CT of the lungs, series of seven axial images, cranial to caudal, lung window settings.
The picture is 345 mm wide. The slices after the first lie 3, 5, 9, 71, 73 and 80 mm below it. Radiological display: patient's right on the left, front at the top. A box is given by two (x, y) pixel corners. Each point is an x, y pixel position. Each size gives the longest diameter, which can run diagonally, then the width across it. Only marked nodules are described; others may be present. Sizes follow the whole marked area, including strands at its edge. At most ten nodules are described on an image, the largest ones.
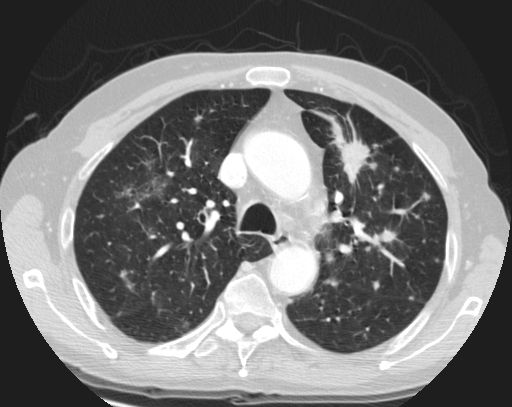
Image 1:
12 lesions are seen on this slice. (1) Pulmonary nodule, 0.6 x 0.4 cm, in the right upper zone, posterior, surrounded by aerated lung, within (120, 270)-(126, 277). (2) 0.5 x 0.3 cm pulmonary nodule in the upper zone of the right lung, anterior, within (195, 116)-(201, 120). (3) Solid pulmonary nodule, 0.8 x 0.6 cm, in the left upper lobe, within (326, 251)-(334, 262). (4) Pulmonary nodule, 0.9 x 0.4 cm, in the left upper lung, posteriorly, within (325, 279)-(337, 285). (5) Solid mass, 3.0 x 2.0 cm, in the left upper lobe, anteriorly, within (340, 140)-(370, 184). (6) Pulmonary nodule, 0.4 x 0.3 cm, in the upper zone of the left lung, away from the chest wall, at (368, 249). (7) Pulmonary nodule, 0.6 x 0.4 cm, in the left lung, within (369, 163)-(378, 169). (8) 0.6 x 0.5 cm pulmonary nodule in the left upper zone, posterior, surrounded by aerated lung, within (373, 281)-(379, 290). (9) Solid pulmonary nodule, 1.6 x 0.8 cm, in the left lung, within (374, 230)-(397, 241). (10) 0.5 x 0.4 cm pulmonary nodule in the left upper lung, peripheral, within (423, 193)-(430, 199).
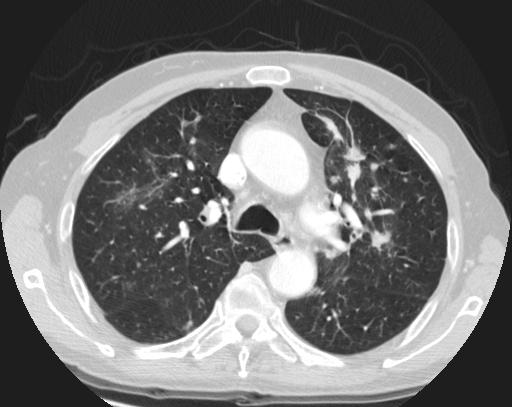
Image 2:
There are ten pulmonary nodules on this slice. (1) Pulmonary nodule, 0.9 x 0.5 cm, in the upper zone of the right lung, posteriorly, against the mediastinum or hilum, within (183, 320)-(192, 331). (2) 0.6 x 0.5 cm pulmonary nodule in the right lung, anterior, surrounded by aerated lung, within (189, 136)-(196, 144). (3) Pulmonary nodule, 0.6 x 0.5 cm, in the right lung, surrounded by aerated lung, within (191, 187)-(200, 194). (4) Pulmonary nodule, 0.6 x 0.5 cm, in the left lung, within (331, 176)-(340, 184). (5) 1.5 x 1.0 cm solid pulmonary nodule in the left upper lobe, anteriorly, within (344, 146)-(365, 160). (6) 1.9 x 1.2 cm solid pulmonary nodule in the left upper lobe, anteriorly, within (345, 162)-(362, 189). (7) 0.6 x 0.4 cm pulmonary nodule in the left lung, within (371, 164)-(378, 170). (8) 1.5 x 1.2 cm solid pulmonary nodule in the left lung, within (372, 231)-(390, 248). (9) 0.4 x 0.4 cm pulmonary nodule in the left lung, anterior, at (392, 146). (10) 0.4 x 0.3 cm pulmonary nodule in the left lung, at (405, 180).
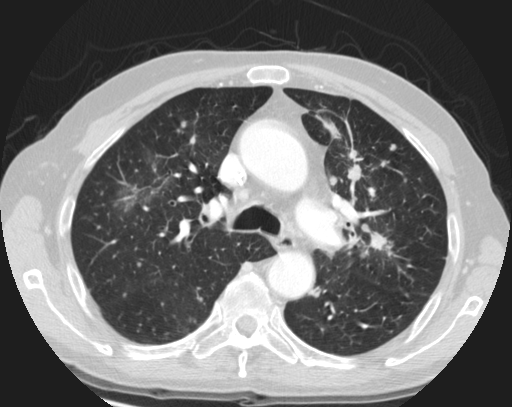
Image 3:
Ten nodules are seen on this slice. (1) 0.3 x 0.2 cm pulmonary nodule in the right lung, posterior, surrounded by aerated lung, at (124, 295). (2) Pulmonary nodule, 0.4 x 0.3 cm, in the right lung, surrounded by aerated lung, at (138, 264). (3) Pulmonary nodule, 0.6 x 0.5 cm, in the right lung, anteriorly, surrounded by aerated lung, at (183, 125). (4) Pulmonary nodule, 0.6 x 0.4 cm, in the right lung, anterior, surrounded by aerated lung, at (193, 140). (5) Pulmonary nodule, 0.7 x 0.6 cm, in the left lung, within (330, 176)-(337, 185). (6) 1.2 x 1.0 cm solid pulmonary nodule in the left upper lobe, anterior, within (348, 164)-(361, 180). (7) 0.6 x 0.4 cm pulmonary nodule in the left lung, within (369, 188)-(376, 196). (8) Solid pulmonary nodule, 1.3 x 1.3 cm, in the left lung, within (370, 231)-(387, 249). (9) Pulmonary nodule, 0.5 x 0.4 cm, in the left lung, at (384, 163). (10) Pulmonary nodule, 0.6 x 0.4 cm, in the left lung, anterior, subpleural, within (390, 144)-(396, 151).
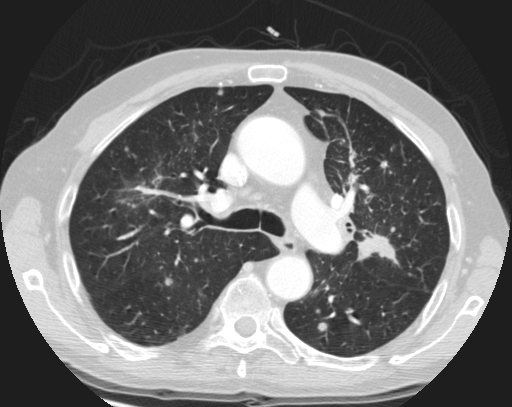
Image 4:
This slice shows at least eight lesions. (1) 0.4 x 0.3 cm pulmonary nodule in the right lung, anteriorly, close to the pleura, at (126, 148). (2) 0.6 x 0.6 cm pulmonary nodule in the right lung, posterior, surrounded by aerated lung, within (166, 277)-(173, 285). (3) Pulmonary nodule, 0.4 x 0.4 cm, in the right lung, surrounded by aerated lung, at (196, 260). (4) Pulmonary nodule, 0.6 x 0.5 cm, in the right lung, anterior, abutting the pleura, within (217, 89)-(223, 96). (5) 0.5 x 0.4 cm pulmonary nodule in the left lung, posterior, surrounded by aerated lung, within (315, 309)-(321, 313). (6) Pulmonary nodule, 0.7 x 0.6 cm, in the left lung, posteriorly, within (318, 323)-(327, 331). (7) 3.2 x 2.6 cm irregular mass or group of merging nodules in the left lung, within (355, 233)-(399, 264). (8) Pulmonary nodule, 0.5 x 0.4 cm, in the left lung, within (381, 162)-(387, 168).
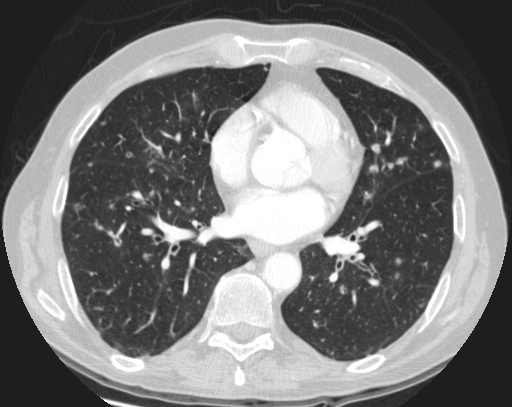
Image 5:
Nine nodules are seen on this slice. (1) Pulmonary nodule, 0.4 x 0.3 cm, in the lower zone of the right lung, at (90, 164). (2) Pulmonary nodule, 0.3 x 0.3 cm, in the lower zone of the right lung, anteriorly, close to the pleura, at (103, 122). (3) Pulmonary nodule, 0.6 x 0.4 cm, in the lower zone of the right lung, away from the chest wall, within (124, 152)-(133, 157). (4) Pulmonary nodule, 0.6 x 0.5 cm, in the left lower zone, within (362, 192)-(369, 199). (5) 0.6 x 0.6 cm pulmonary nodule in the lower zone of the left lung, within (371, 166)-(378, 174). (6) 0.9 x 0.8 cm pulmonary nodule in the left lower lung, anteriorly, within (370, 143)-(381, 155). (7) 0.5 x 0.3 cm pulmonary nodule in the lower zone of the left lung, away from the chest wall, at (391, 165). (8) Pulmonary nodule, 0.6 x 0.4 cm, in the lower zone of the left lung, surrounded by aerated lung, within (396, 158)-(403, 164). (9) 0.5 x 0.4 cm pulmonary nodule in the left lower zone, within (434, 161)-(441, 165).
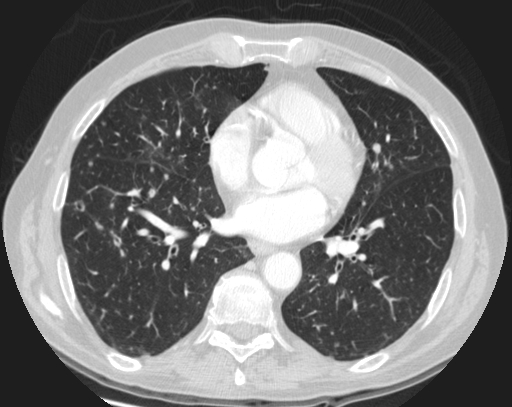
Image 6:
Seven nodules are seen on this slice. (1) Pulmonary nodule, 0.5 x 0.4 cm, in the right lower lung, within (88, 162)-(94, 167). (2) 0.6 x 0.4 cm pulmonary nodule in the right lower lung, surrounded by aerated lung, within (108, 203)-(115, 209). (3) 0.5 x 0.5 cm pulmonary nodule in the right lower lung, surrounded by aerated lung, within (148, 167)-(154, 172). (4) 0.6 x 0.5 cm pulmonary nodule in the lower zone of the right lung, surrounded by aerated lung, within (148, 188)-(156, 195). (5) Pulmonary nodule, 0.5 x 0.4 cm, in the right lower zone, away from the chest wall, at (166, 176). (6) Pulmonary nodule, 0.5 x 0.4 cm, in the left lower zone, within (372, 164)-(378, 169). (7) 0.7 x 0.5 cm pulmonary nodule in the left lower lung, anterior, within (371, 145)-(380, 151).
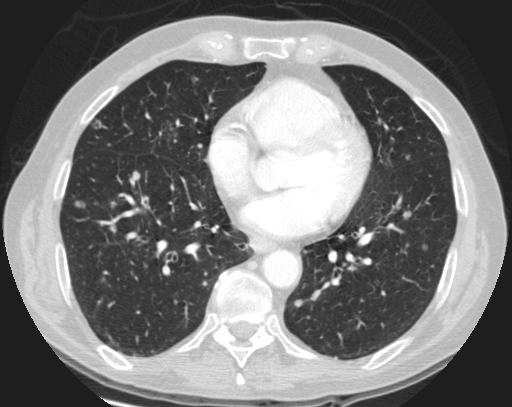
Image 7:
This slice shows six pulmonary nodules. (1) 0.6 x 0.4 cm pulmonary nodule in the lower zone of the right lung, peripheral, within (75, 200)-(83, 206). (2) Pulmonary nodule, 0.6 x 0.5 cm, in the lower zone of the right lung, within (133, 171)-(139, 178). (3) 0.8 x 0.6 cm pulmonary nodule in the lower zone of the left lung, posteriorly, within (292, 299)-(302, 307). (4) 0.6 x 0.5 cm pulmonary nodule in the left lower zone, within (404, 211)-(411, 219). (5) 0.4 x 0.4 cm pulmonary nodule in the left lower lung, away from the chest wall, at (408, 156). (6) 0.5 x 0.4 cm pulmonary nodule in the lower zone of the left lung, within (421, 243)-(427, 250).
Impression: These slices show multiple lesions in both lungs.